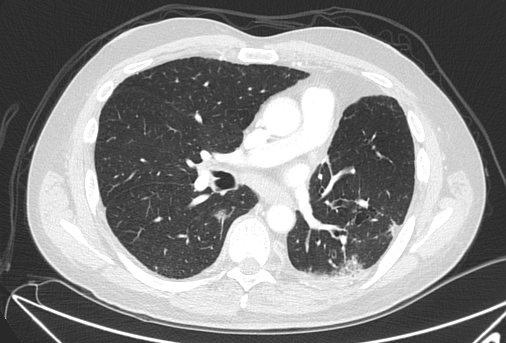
Thoracic CT, contrast-enhanced, axial slice, lung window.
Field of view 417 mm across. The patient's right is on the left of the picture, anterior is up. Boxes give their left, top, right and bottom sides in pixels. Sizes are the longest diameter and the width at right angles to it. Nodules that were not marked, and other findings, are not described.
There is a nodule in the mid zone of the right lung, measuring about 12 x 10 mm. Position: left=214, top=210, right=225, bottom=222.